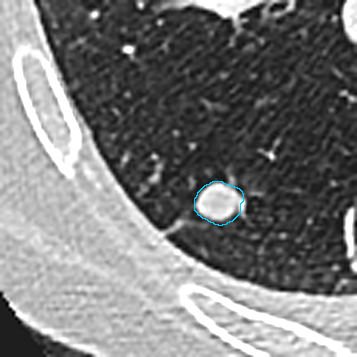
CT of the chest, targeted axial image, lung window settings.
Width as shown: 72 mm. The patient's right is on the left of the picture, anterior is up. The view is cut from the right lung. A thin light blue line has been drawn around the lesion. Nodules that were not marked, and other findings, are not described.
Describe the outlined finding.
There is a solid lung nodule in the right lung, peripheral, measuring about 10 x 8 mm.
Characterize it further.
It is dense throughout, with no ground-glass part.